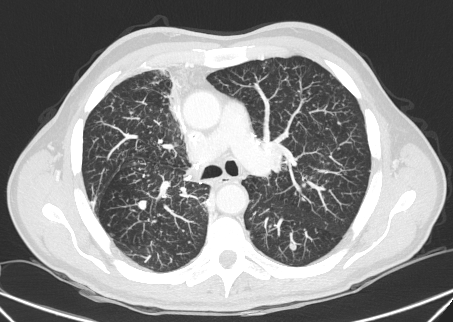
Chest CT, contrast-enhanced, 11 mm axial MIP, lung window (level -500, width 1500 HU).
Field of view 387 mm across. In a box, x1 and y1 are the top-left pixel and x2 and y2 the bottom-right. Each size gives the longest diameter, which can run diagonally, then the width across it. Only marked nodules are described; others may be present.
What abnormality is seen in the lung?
Solid pulmonary nodule in the left lung, posteriorly, about 8 mm.
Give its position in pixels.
It lies within x1=289 y1=244 x2=297 y2=251.